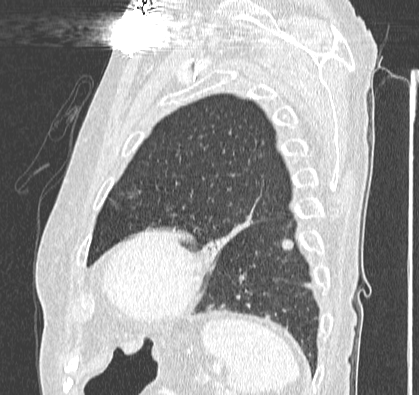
Thoracic CT, contrast-enhanced, sagittal reformatted image, lung window settings.
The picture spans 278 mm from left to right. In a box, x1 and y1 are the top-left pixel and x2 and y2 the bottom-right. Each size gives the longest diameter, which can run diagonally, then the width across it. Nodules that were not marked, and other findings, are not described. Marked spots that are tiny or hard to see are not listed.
This plane shows a solid nodule of about 10 x 8 mm in the lung, posterior. It is dense throughout, with no ground-glass part. Position: x1=282 y1=238 x2=294 y2=251.